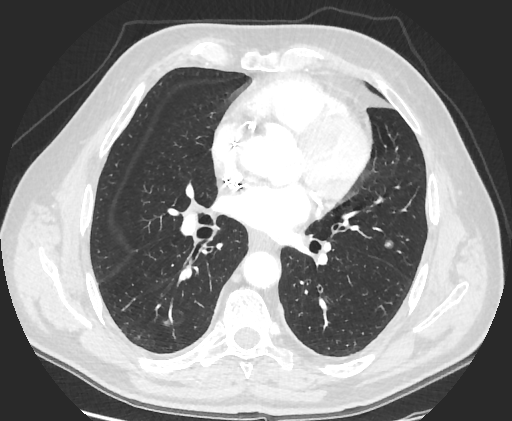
Chest CT with intravenous contrast, six axial slices from top to bottom, lung window.
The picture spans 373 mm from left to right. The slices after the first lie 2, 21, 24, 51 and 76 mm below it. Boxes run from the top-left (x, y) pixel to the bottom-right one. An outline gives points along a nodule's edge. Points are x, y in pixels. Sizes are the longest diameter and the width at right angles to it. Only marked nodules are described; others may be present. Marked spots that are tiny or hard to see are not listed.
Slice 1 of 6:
Two nodules are seen on this slice. (1) Lung nodule, 5 mm, in the mid zone of the right lung, posterior, away from the chest wall, within (164, 320) to (170, 326). (2) 6 mm lung nodule in the left lung, away from the chest wall, within (385, 241) to (393, 247).
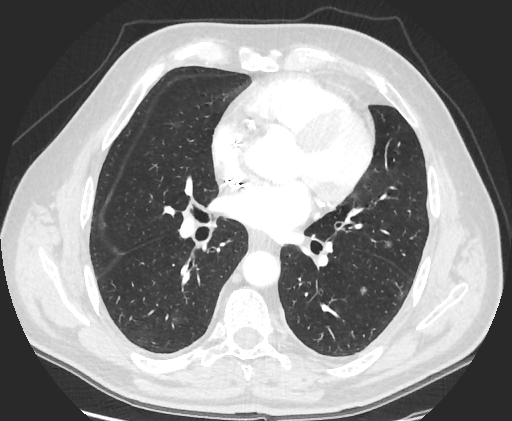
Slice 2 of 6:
There are two pulmonary nodules on this slice. (1) Lung nodule, 6 by 4 mm, in the left lung, posteriorly, away from the chest wall, at (363, 290). (2) Lung nodule, 6 by 4 mm, in the left lung, surrounded by aerated lung, at (389, 243).
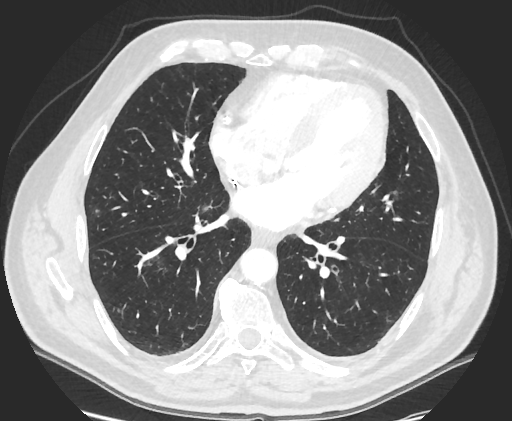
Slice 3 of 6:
This slice shows at least two nodules. (1) 3 mm lung nodule in the right lower zone, at (205, 209). (2) 3 mm lung nodule in the left lower lung, surrounded by aerated lung, at (395, 192).
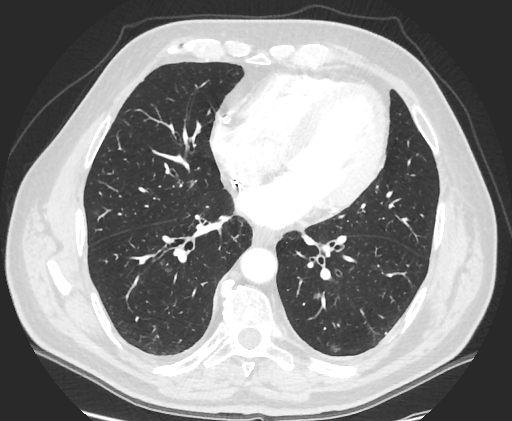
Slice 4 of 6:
Lung nodule in the left lower lung, posterior, away from the chest wall, about 5 mm. It lies at (318, 295).
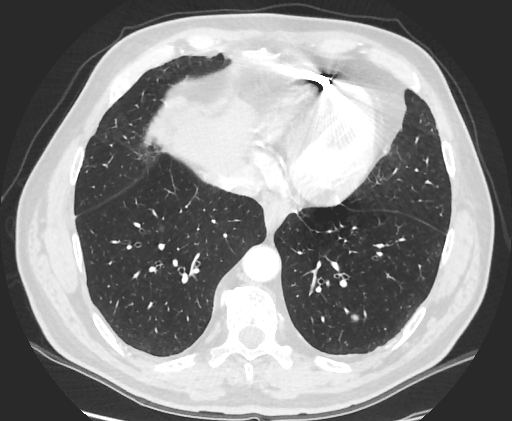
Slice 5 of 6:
A lung nodule is seen in the lower zone of the left lung, posteriorly, away from the chest wall; it measures about 7 mm on this slice. It lies within (351, 315) to (359, 321).
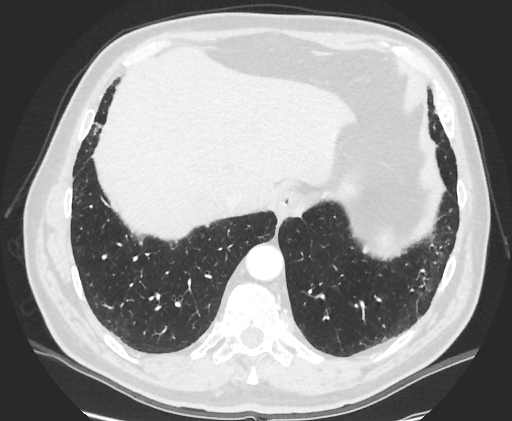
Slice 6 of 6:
This slice shows an irregular nodule or cluster of touching nodules of about 10 by 5 mm in the right basal zone, anteriorly. Outline: 96,122 94,135 96,134 98,129 102,126.
IMPRESSION: These slices show multiple nodules in both lungs.